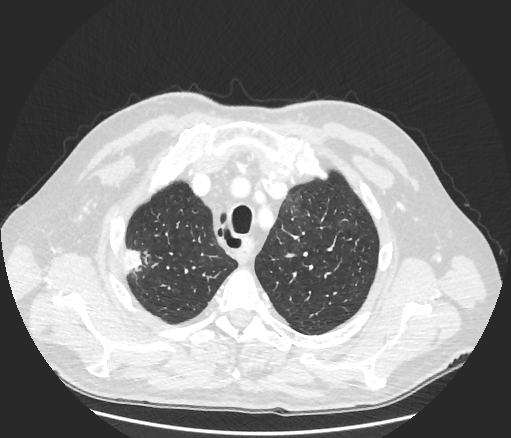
CT of the lungs, transverse slice, lung window.
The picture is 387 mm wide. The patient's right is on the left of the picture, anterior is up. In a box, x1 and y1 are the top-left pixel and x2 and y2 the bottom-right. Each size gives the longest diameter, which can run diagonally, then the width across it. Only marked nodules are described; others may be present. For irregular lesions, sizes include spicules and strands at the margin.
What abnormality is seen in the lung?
Solid nodule in the right apical zone, about 21 by 18 mm.
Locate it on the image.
Position: x1=125 y1=248 x2=141 y2=274.